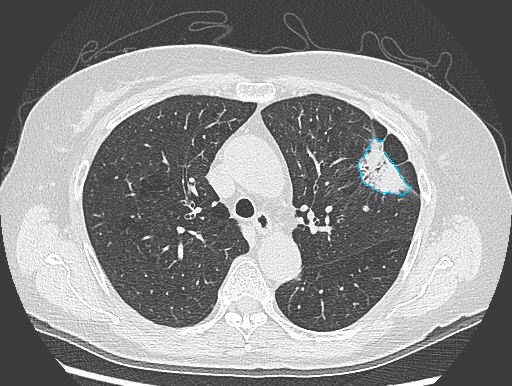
Thoracic CT, axial slice, lung window (level -600, width 1600 HU).
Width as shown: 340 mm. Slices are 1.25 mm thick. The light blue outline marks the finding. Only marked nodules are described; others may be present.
A solid mass is seen in the upper zone of the left lung; it measures about 42 by 26 mm on this slice.